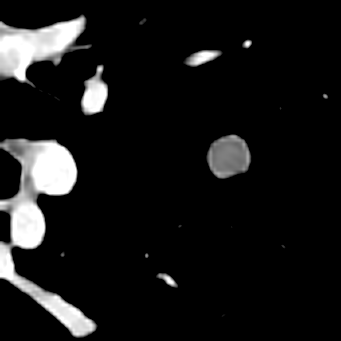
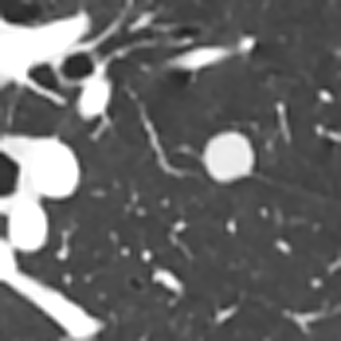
Thoracic CT, several views of one nodule.
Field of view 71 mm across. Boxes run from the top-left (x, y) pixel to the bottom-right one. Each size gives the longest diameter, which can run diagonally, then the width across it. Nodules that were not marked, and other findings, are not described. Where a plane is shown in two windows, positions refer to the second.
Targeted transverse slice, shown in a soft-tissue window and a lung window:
This slice shows a solid nodule of about 1.2 x 1.0 cm in the lung, away from the chest wall. On the soft-tissue window it remains visible, about 20 HU. Location on the image: (208, 129) to (254, 183).
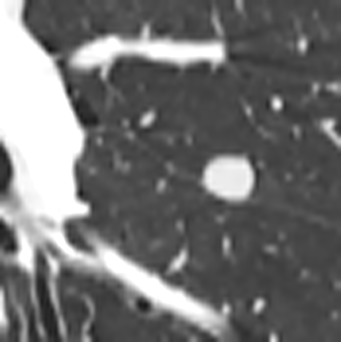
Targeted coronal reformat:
It measures about 1.2 x 1.1 cm on this plane. Location on the image: (206, 156) to (255, 203).
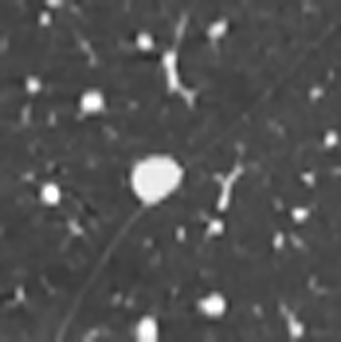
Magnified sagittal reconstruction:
It measures about 1.2 x 1.0 cm on this plane. Location on the image: (132, 156) to (183, 203).
IMPRESSION: Solid nodule in the lung. It measures 1.2 x 1.0 cm on its widest slice and 10 mm from top to bottom, volume about 660 mm³.